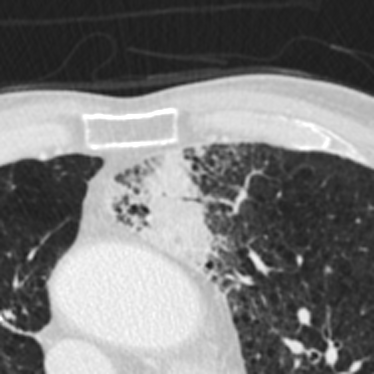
CT of the lungs, series of seven magnified axial images, cranial to caudal, lung window settings.
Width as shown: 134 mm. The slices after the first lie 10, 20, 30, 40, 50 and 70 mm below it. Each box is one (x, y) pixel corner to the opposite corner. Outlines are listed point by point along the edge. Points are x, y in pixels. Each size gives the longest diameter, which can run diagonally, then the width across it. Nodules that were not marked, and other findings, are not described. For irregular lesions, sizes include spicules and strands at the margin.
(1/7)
There is a solid lung mass, measuring about 50 by 44 mm. Position: (109, 145) to (219, 276).
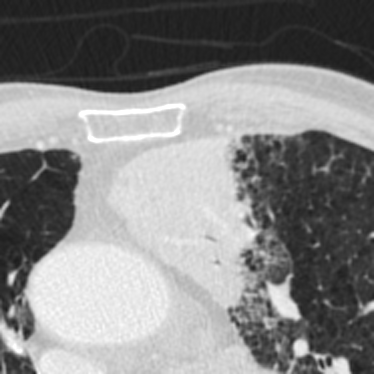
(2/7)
A solid lung mass is seen; it measures about 65 by 52 mm on this slice. It is dense throughout, with no ground-glass part. Position: (109, 135) to (256, 309).
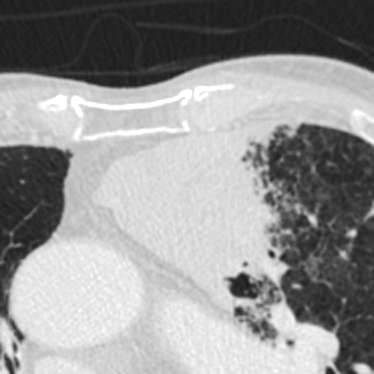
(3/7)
A lobulated or irregular solid lung mass is seen; it measures about 79 by 68 mm on this slice. Position: (99, 123) to (304, 311).
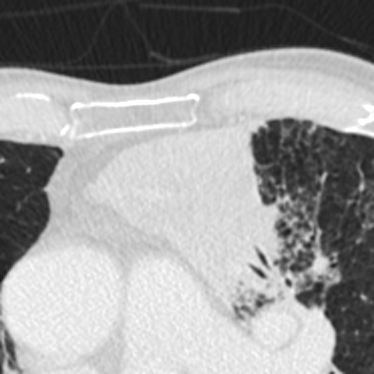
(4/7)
There is an irregularly shaped solid lung mass, measuring about 77 by 66 mm. Location on the image: (89, 121) to (281, 312).
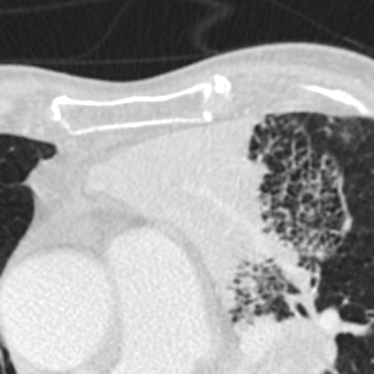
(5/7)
There is an irregularly shaped solid lung mass, measuring about 90 by 70 mm. Its edge follows 85,167 83,196 185,238 229,314 234,296 224,289 243,264 271,258 305,287 294,253 252,201 266,176 250,148 264,113 163,135.
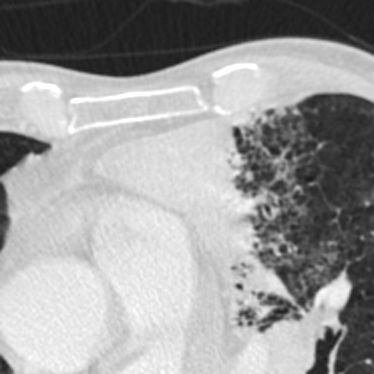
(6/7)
Solid lung mass, about 78 by 50 mm. Its edge follows 103,153 97,174 181,212 199,232 221,272 234,326 236,301 254,302 233,286 260,291 262,280 242,219 252,202 231,184 240,153 228,119.
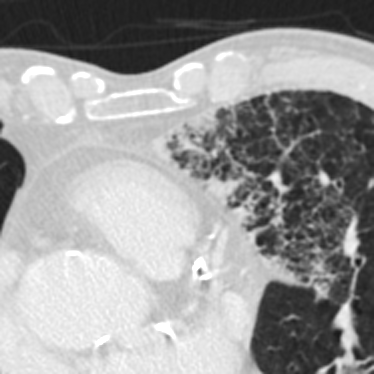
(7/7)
This slice shows a solid lung mass of about 46 by 28 mm. Its bounding box is (155, 108) to (248, 230).
Impression: Solid lung mass, up to 90 mm on these images.